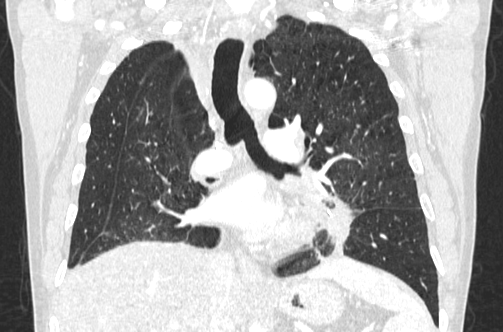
Chest CT, coronal reformatted image, lung window (level -550, width 1400 HU).
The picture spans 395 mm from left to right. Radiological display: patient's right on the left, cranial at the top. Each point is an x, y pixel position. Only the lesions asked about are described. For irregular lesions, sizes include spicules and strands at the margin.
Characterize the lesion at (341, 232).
Solid lung mass in the left lower zone, about 27 by 22 mm.